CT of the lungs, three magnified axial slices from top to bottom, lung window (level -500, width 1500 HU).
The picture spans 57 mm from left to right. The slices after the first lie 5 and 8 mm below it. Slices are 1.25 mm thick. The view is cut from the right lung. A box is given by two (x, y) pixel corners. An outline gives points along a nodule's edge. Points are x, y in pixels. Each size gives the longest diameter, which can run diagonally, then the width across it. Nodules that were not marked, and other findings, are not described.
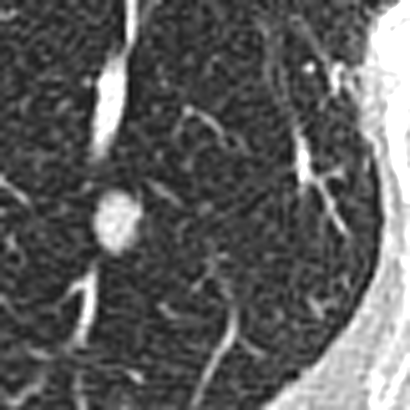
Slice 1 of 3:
Solid pulmonary nodule in the right lung, about 8 x 6 mm. This slice passes near its upper edge. Its outline runs through (125, 197) (113, 198) (96, 222) (114, 257) (123, 253) (141, 217).
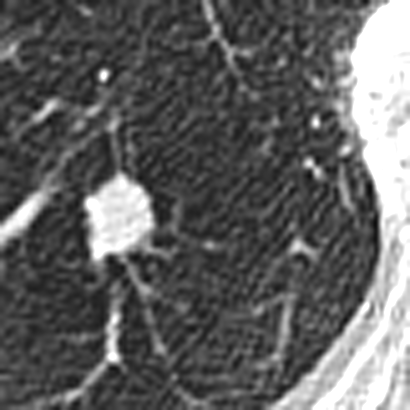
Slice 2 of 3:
This slice shows an ovoid solid pulmonary nodule of about 12 x 9 mm in the right lung, surrounded by aerated lung. It is dense throughout, with no ground-glass part. Its outline runs through (116, 177) (91, 206) (91, 253) (99, 262) (146, 240) (156, 218) (150, 199).
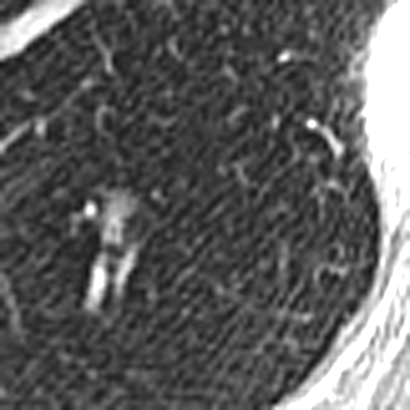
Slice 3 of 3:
Solid pulmonary nodule in the right lung, about 6 x 4 mm. It is larger on the slices above. Position: (111, 192)-(141, 232).
Summary: Solid pulmonary nodule in the right lung, up to 12 mm on these images.